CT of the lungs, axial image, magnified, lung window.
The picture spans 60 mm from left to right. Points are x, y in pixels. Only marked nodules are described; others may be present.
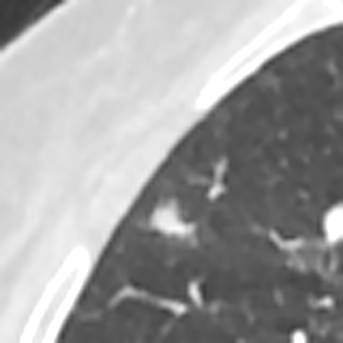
Description: This slice shows a solid nodule of about 9 x 7 mm in the lung, close to the pleura. Position: (166, 219).